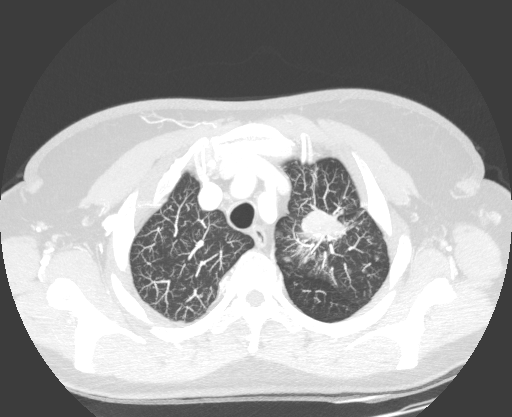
Thoracic CT, contrast-enhanced, 10 mm axial MIP, lung window (level -600, width 1600 HU).
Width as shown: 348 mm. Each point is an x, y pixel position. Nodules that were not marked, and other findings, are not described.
FINDINGS: Solid mass in the left upper lobe, about 32 x 22 mm. Location on the image: (316, 225).
Impression: 32 mm solid mass in the left upper lobe.